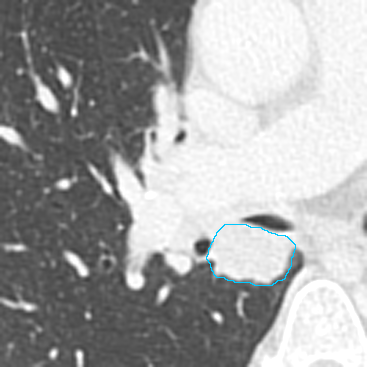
CT of the chest, magnified axial slice, lung window (level -600, width 1600 HU).
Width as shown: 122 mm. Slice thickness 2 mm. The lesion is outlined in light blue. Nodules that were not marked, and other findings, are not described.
Ovoid solid mass in the lung, abutting the mediastinal or hilar structures, about 29 x 21 mm. It is of uniform soft-tissue density and hides the vessels within it.